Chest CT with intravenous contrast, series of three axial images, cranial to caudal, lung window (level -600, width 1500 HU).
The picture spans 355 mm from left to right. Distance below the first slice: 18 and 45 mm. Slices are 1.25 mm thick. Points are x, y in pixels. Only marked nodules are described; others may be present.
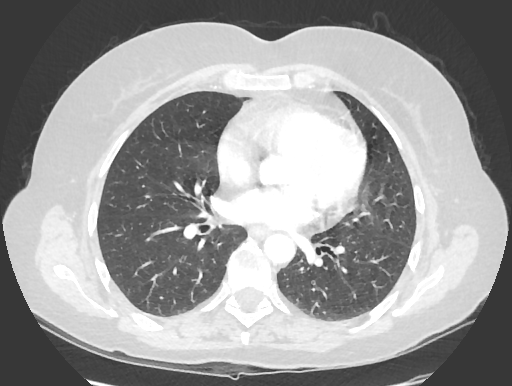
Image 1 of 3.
No nodule is marked on this slice.
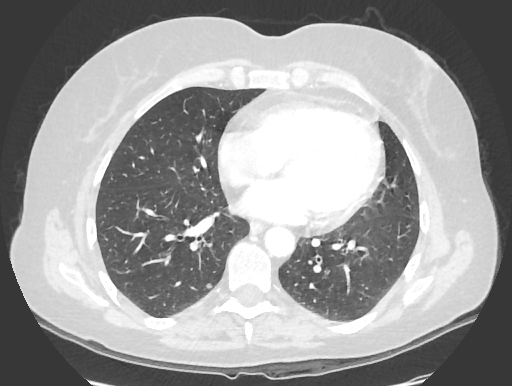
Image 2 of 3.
This slice shows a lung nodule of about 0.4 x 0.4 cm in the lower zone of the right lung, posteriorly. Position: (209, 286).
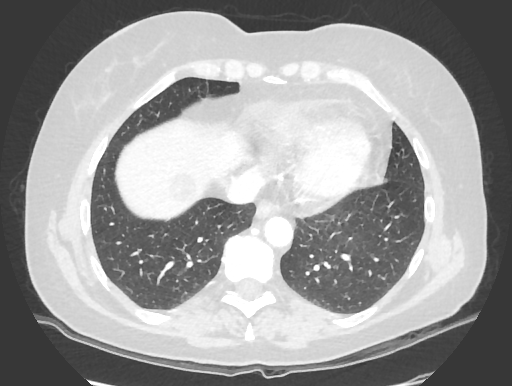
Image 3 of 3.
No nodule is marked on this slice.
IMPRESSION: Lung nodule in the right lower zone, up to 0.4 cm on these images.